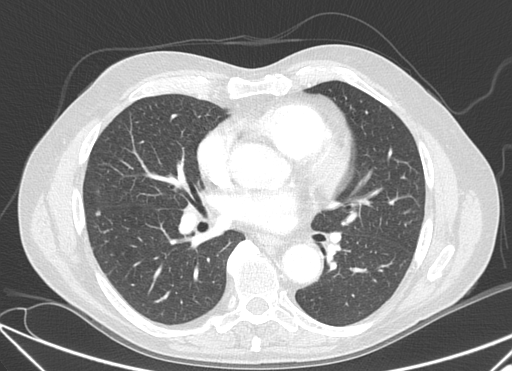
CT of the chest, contrast-enhanced, whole-chest slice followed by magnified views.
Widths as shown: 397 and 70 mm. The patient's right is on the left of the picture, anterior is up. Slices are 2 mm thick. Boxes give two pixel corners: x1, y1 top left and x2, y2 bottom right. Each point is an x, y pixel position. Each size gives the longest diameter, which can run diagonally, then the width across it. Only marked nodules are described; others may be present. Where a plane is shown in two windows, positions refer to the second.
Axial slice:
A nodule is seen in the right mid zone, peripheral; it measures about 0.5 x 0.4 cm on this slice. Location on the image: (98, 214).
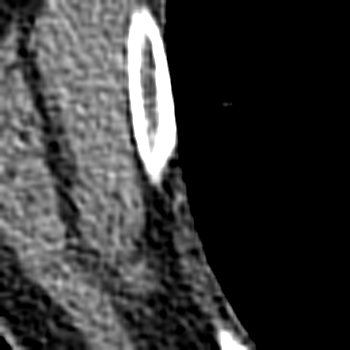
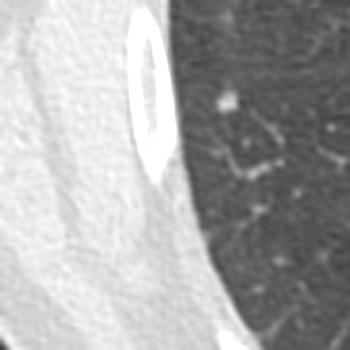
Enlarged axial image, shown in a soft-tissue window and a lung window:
A nodule is seen in the lung, peripheral; it measures about 0.5 x 0.4 cm on this slice. Its bounding box is x1=219 y1=90 x2=241 y2=114.
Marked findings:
Nodule in the mid zone of the right lung, up to 0.5 cm on these images.